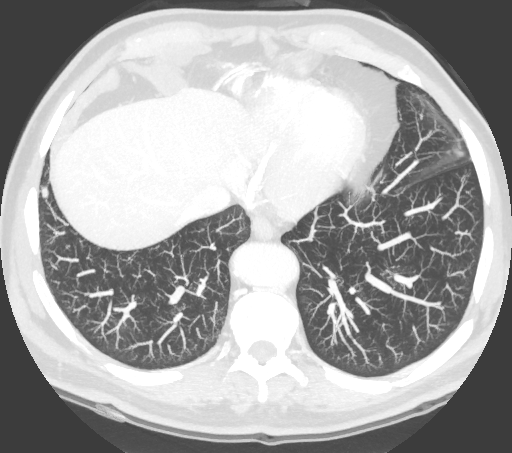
CT of the lungs with intravenous contrast, axial MIP over 11 mm, lung window.
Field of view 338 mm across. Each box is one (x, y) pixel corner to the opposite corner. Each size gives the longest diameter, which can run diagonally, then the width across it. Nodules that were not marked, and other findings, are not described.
Findings: This projection shows a lung nodule of about 0.8 x 0.4 cm in the right lower zone. Position: (42, 187) to (48, 198).
IMPRESSION: Right lower zone: lung nodule, 0.8 cm.